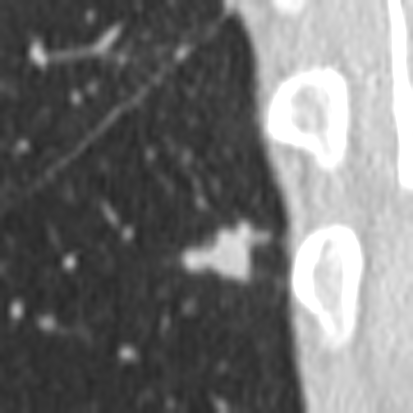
Chest CT, targeted sagittal reformatted image, lung window settings.
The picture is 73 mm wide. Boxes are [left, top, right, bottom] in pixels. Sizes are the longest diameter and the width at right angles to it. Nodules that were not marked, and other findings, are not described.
Solid nodule in the lung, about 14 x 10 mm. It is of uniform soft-tissue density and hides the vessels within it. Location on the image: [187, 222, 260, 282].